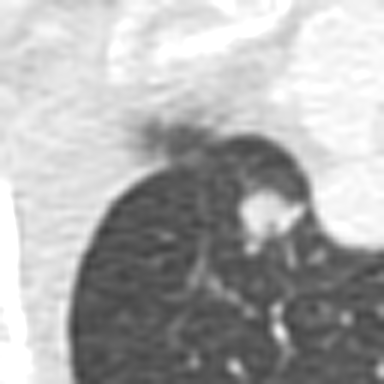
Chest CT, targeted transverse slice, lung window settings.
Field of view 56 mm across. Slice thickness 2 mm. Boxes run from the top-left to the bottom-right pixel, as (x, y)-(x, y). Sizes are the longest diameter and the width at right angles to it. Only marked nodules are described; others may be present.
On this image: Solid nodule in the lung, about 8 x 6 mm. Position: (246, 198)-(299, 236).